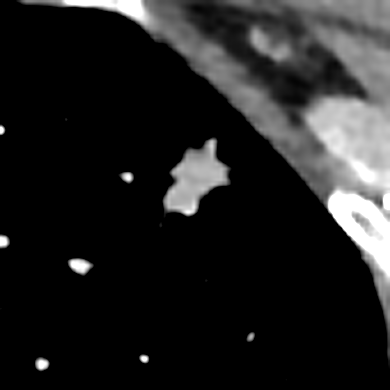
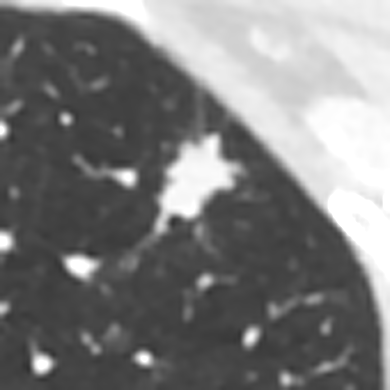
Chest CT, magnified transverse slice, mediastinal window, then lung window.
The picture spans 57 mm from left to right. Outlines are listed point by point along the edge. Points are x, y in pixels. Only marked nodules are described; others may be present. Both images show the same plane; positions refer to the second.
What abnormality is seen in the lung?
A solid nodule is seen in the lung, close to the pleura; it measures about 12 by 8 mm on this slice.
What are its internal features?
Distance to the pleura is about 5 mm.
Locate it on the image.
Its edge follows 214,139 190,147 171,170 168,210 192,215 212,188 228,181.